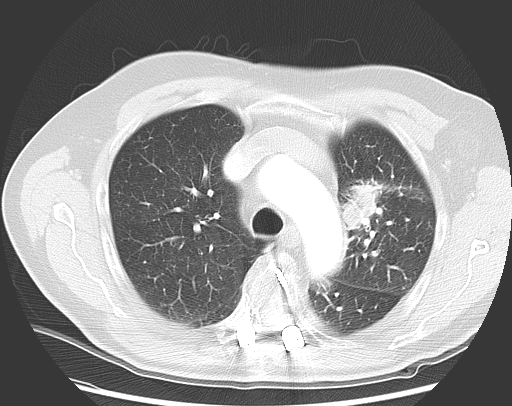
CT of the lungs, axial slice, lung window settings.
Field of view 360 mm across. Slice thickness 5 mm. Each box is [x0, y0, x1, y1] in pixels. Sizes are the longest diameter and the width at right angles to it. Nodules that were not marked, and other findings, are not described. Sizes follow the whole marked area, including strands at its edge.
On this image: Solid lung mass in the left upper lobe, about 36 x 23 mm. Position: [342, 185, 380, 228].